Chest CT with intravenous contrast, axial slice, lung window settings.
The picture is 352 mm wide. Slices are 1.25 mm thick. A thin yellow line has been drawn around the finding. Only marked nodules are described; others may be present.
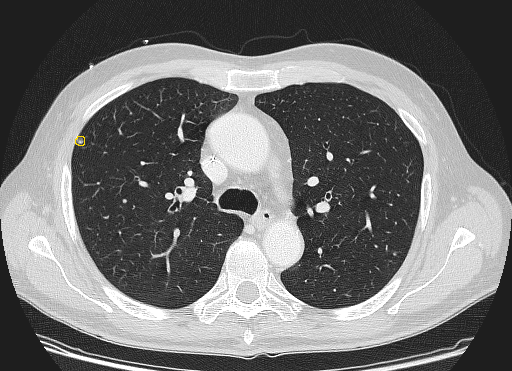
Findings: Nodule in the right upper lung, anteriorly, against the costal pleura, about 6 mm.
Conclusion: Right upper zone: nodule, 6 mm.